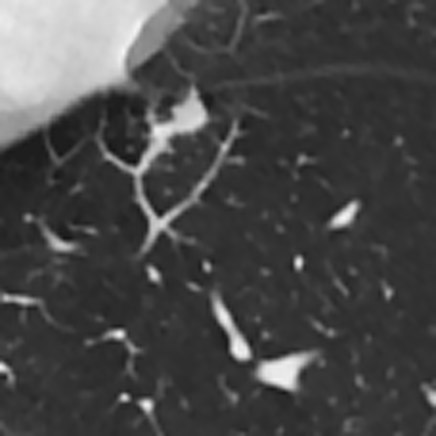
Thoracic CT, three magnified axial slices from top to bottom, lung window (level -450, width 1500 HU).
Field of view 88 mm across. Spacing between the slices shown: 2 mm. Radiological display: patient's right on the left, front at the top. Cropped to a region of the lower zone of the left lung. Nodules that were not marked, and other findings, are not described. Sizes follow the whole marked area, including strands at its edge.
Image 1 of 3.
A cluster of touching nodules or irregular nodule is seen in the lower zone of the left lung; it measures about 20 x 8 mm on this slice.
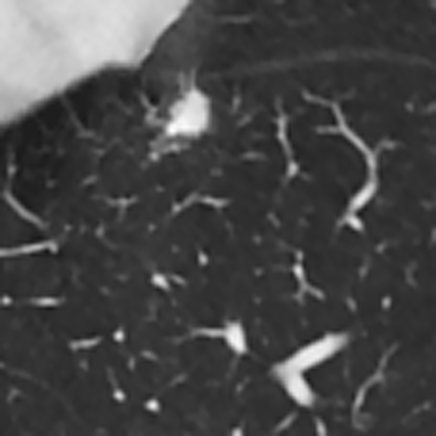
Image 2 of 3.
There is a solid pulmonary nodule in the left lower lung, measuring about 12 x 9 mm.
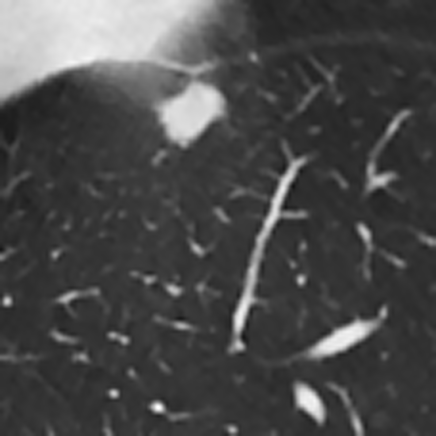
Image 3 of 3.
This slice shows a solid pulmonary nodule of about 16 x 12 mm in the left lower zone. It is of uniform soft-tissue density and hides the vessels within it.
IMPRESSION: Solid pulmonary nodule in the left lower lung, up to 20 mm on these images.